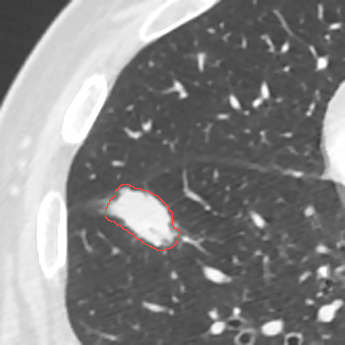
Thoracic CT, magnified axial slice, lung window settings.
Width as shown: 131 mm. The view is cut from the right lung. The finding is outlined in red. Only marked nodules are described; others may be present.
Findings: Pulmonary nodule in the right lung, close to the pleura, about 2.9 x 2.0 cm.